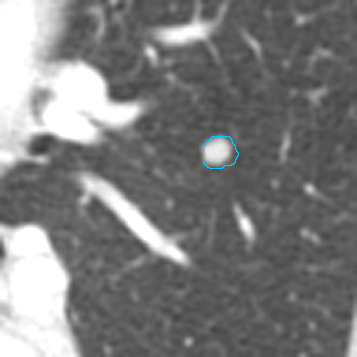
CT of the chest, enlarged axial image, lung window settings.
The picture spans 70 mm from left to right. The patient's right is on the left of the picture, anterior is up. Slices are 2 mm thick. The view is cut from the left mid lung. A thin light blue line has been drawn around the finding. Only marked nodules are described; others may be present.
Nodule in the mid zone of the left lung, surrounded by aerated lung, about 7 mm.